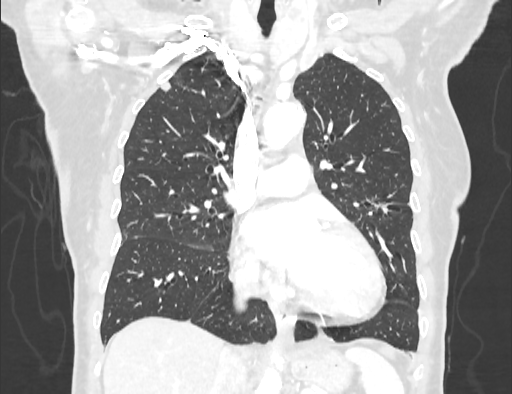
CT of the chest with intravenous contrast, coronal reformat, lung window.
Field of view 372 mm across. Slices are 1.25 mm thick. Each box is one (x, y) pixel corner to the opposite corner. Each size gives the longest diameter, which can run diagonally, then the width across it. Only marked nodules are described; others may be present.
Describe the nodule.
Solid lesion in the right upper lobe, about 6 mm.
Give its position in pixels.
It lies within (162, 84) to (169, 90).